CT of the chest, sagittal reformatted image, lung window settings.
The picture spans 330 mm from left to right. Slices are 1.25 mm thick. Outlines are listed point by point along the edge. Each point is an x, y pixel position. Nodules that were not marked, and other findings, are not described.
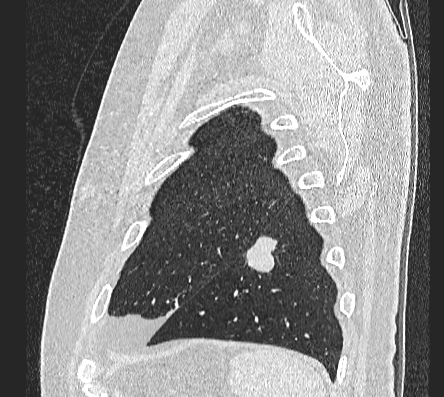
On this image: This plane shows a solid mass of about 27 by 24 mm in the lung. It is of uniform soft-tissue density and hides the vessels within it. Outline: 259,239 251,249 248,249 248,260 254,270 266,272 274,266 275,259 272,256 272,251 274,250 276,241 272,239.